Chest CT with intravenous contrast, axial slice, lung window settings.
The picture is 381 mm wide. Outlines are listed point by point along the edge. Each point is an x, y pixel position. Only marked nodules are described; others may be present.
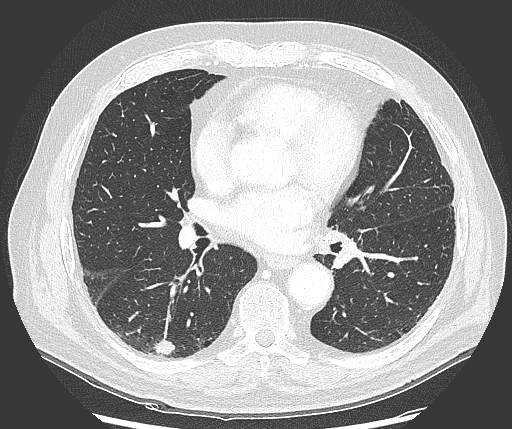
Findings: A solid pulmonary nodule is seen in the mid zone of the right lung, posterior, against the costal pleura; it measures about 16 by 13 mm on this slice. Outline: 162,339 155,347 155,350 159,354 162,353 168,355 175,349 175,345 170,341.